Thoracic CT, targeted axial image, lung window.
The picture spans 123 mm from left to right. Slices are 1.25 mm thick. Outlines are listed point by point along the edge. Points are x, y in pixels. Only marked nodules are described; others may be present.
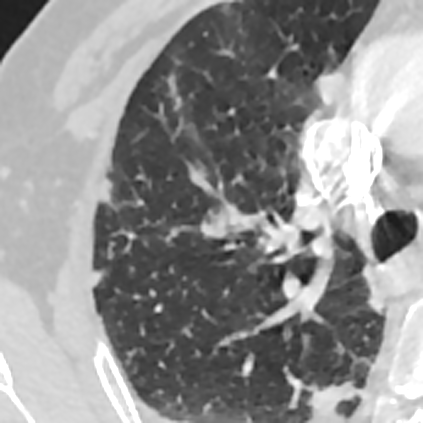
FINDINGS: This slice shows two pulmonary nodules. (1) 17 by 10 mm solid nodule, outline 257,217 245,215 234,205 225,205 203,221 201,231 210,239 222,239 247,229. (2) Solid nodule, 17 by 11 mm, outline 361,390 353,382 325,387 313,394 308,402 311,417 315,420 346,419 341,405 356,402.
Impression: Multiple pulmonary nodules, up to 17 mm here.